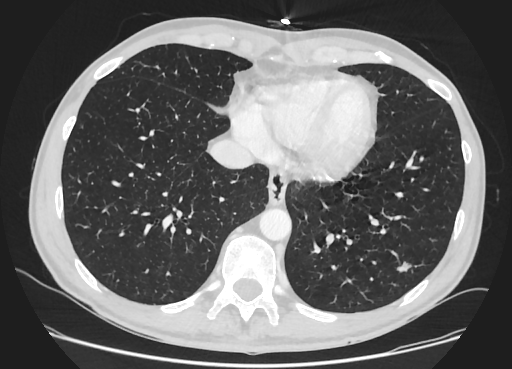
CT of the lungs, contrast-enhanced, axial image through the lower lungs, lung window settings.
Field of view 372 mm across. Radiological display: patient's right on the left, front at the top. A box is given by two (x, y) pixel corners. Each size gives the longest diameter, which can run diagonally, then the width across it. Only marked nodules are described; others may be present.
{"findings": "Nodule in the left lower lobe, posterior, about 1.2 x 0.9 cm.", "position": "Its bounding box is (397, 261)-(412, 272).", "impression": "Nodule in the left lower lobe, 1.2 cm."}